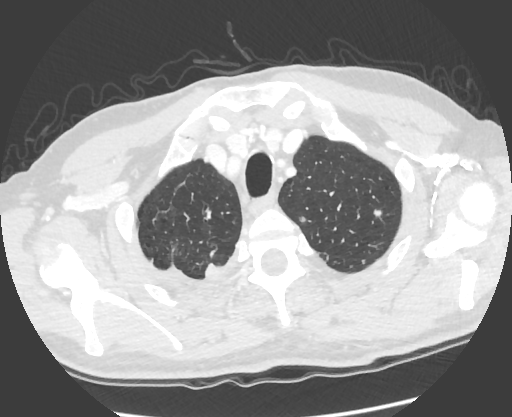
Thoracic CT, transverse slice, lung window settings.
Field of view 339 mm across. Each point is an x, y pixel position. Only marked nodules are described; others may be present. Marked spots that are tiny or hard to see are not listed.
FINDINGS: At least two nodules are seen on this slice. (1) Nodule, 4 mm, in the left apical lung, at (302, 218). (2) Nodule, 6 mm, in the left apical zone, at (378, 214).
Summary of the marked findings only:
Multiple pulmonary nodules in the left lung, up to 6 mm here.